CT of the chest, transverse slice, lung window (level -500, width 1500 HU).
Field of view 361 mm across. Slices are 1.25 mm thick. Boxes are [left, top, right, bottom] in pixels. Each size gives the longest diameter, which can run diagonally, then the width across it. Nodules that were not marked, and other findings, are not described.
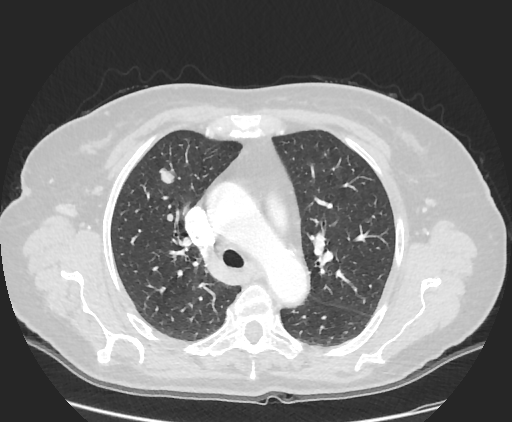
FINDINGS: There are two pulmonary nodules on this slice. (1) 12 by 10 mm pulmonary nodule in the right upper zone, anteriorly, within [160, 168, 174, 184]. (2) 6 mm pulmonary nodule in the upper zone of the right lung, within [167, 213, 173, 221].
IMPRESSION: Two pulmonary nodules in the right lung, the largest 12 mm on this slice.